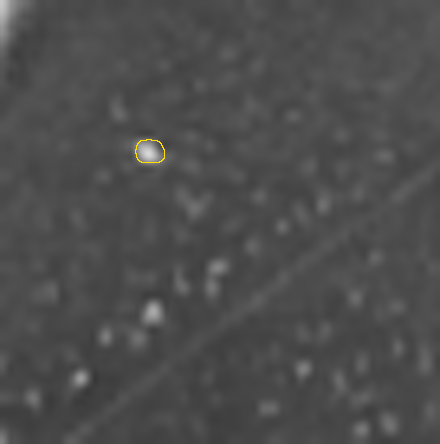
CT of the chest, targeted sagittal reformatted image, lung window.
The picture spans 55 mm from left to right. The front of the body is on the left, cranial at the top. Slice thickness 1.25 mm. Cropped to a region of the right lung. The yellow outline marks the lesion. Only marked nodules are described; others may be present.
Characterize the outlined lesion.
There is a pulmonary nodule in the right lung, measuring about 3 mm.